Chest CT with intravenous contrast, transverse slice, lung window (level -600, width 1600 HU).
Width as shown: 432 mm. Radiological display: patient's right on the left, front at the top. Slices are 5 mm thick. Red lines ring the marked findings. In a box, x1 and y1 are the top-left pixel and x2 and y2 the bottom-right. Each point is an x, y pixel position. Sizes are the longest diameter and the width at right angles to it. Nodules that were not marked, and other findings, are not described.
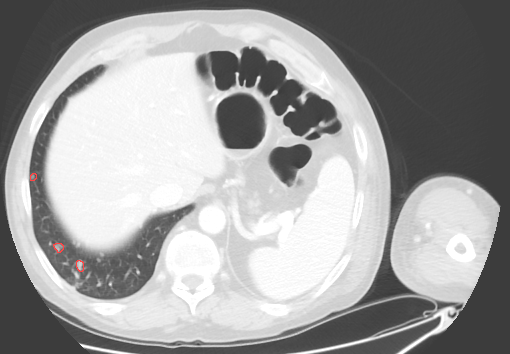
- Findings: There are three pulmonary nodules on this slice. (1) 0.5 x 0.4 cm nodule in the right lung, at (33, 176). (2) Nodule, 0.7 x 0.6 cm, in the right lung, posterior, peripheral, within x1=54 y1=244 x2=62 y2=251. (3) 0.8 x 0.5 cm nodule in the right lung, posterior, at (79, 264).